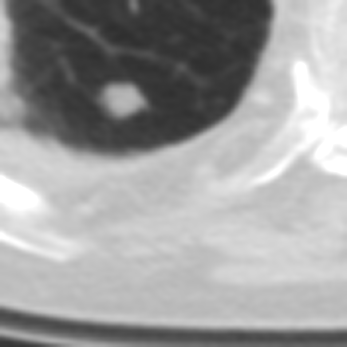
CT of the lungs, targeted transverse slice, lung window settings.
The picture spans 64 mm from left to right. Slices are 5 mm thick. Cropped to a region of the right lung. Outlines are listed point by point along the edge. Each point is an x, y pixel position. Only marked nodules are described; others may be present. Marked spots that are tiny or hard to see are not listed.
- Findings: A lung nodule is seen in the right lung; it measures about 0.6 x 0.5 cm on this slice.
- Position: Its edge follows (112, 91) (110, 105) (116, 113) (136, 109) (140, 100) (133, 88).